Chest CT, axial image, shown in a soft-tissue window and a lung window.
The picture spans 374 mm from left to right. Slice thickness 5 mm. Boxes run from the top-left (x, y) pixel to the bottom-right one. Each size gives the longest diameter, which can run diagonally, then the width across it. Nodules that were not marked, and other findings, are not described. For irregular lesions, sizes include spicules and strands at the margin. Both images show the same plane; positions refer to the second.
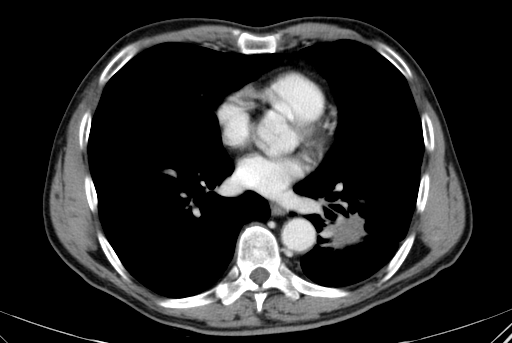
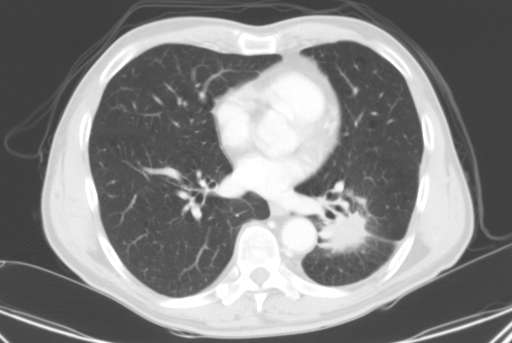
- Findings: There is a solid mass in the left lung, posteriorly, measuring about 3.7 x 2.4 cm.
- Appearance: It is of soft-tissue attenuation, about 40 HU.
- Position: It lies within (322, 213) to (367, 250).
- Impression: Left lung: solid mass, 3.7 cm.